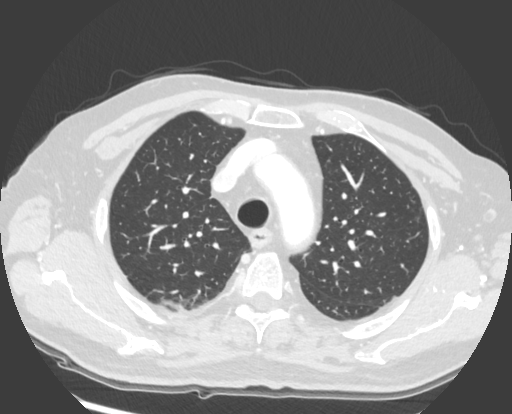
CT of the chest, contrast-enhanced, series of four axial images, cranial to caudal, lung window (level -600, width 1600 HU).
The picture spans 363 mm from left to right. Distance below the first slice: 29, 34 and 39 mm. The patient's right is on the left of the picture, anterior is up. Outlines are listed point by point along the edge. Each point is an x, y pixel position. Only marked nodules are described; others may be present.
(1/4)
No marked nodule on this slice.
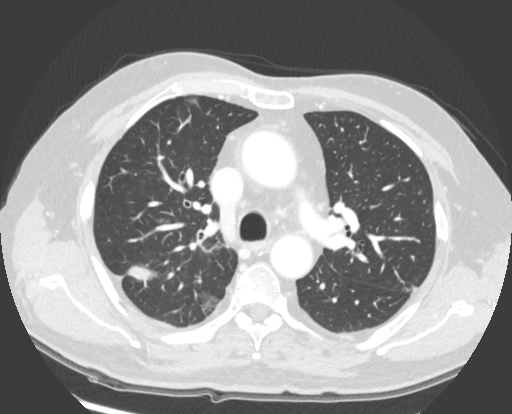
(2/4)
Solid nodule in the right lung, about 15 by 9 mm. Its edge follows 130,275 134,276 137,279 141,278 147,279 151,275 151,273 143,268 137,267 131,268.
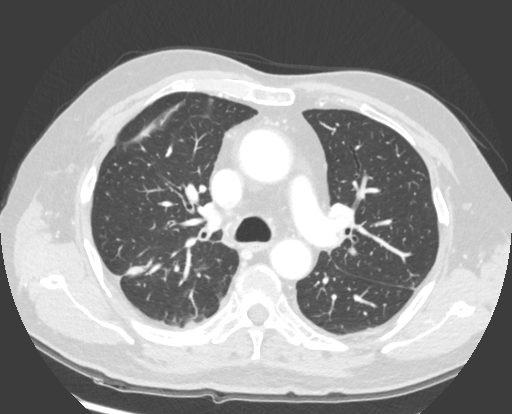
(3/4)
Solid nodule in the right lung, about 12 by 6 mm. Its outline runs through 127,274 136,274 142,272 143,268 133,267 127,272.
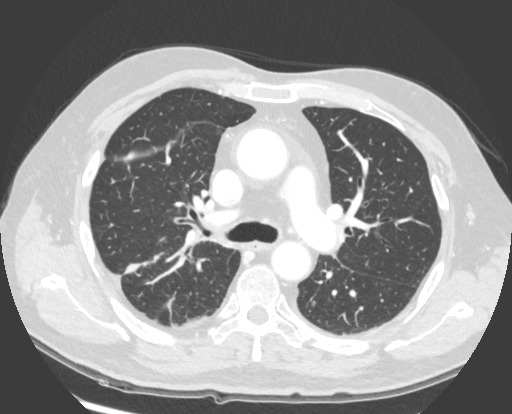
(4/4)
There is a solid nodule in the right lung, measuring about 12 by 5 mm. Its outline runs through 126,273 138,269 141,265 131,265 128,267.
Impression: Nodule in the right lung, up to 15 mm on these images.